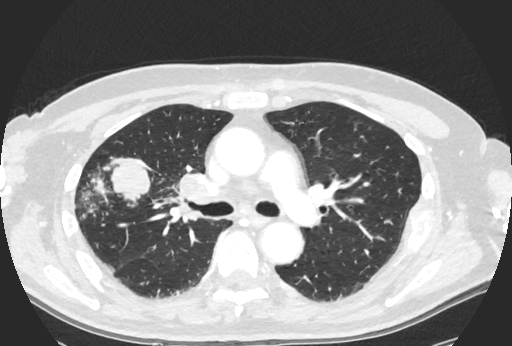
Thoracic CT, axial image through the mid lungs, lung window.
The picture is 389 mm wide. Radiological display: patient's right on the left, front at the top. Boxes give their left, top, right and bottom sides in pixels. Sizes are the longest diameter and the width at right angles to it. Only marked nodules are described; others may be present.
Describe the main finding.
Solid mass in the right mid zone, about 34 x 30 mm.
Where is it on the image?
Location on the image: left=112, top=159, right=149, bottom=200.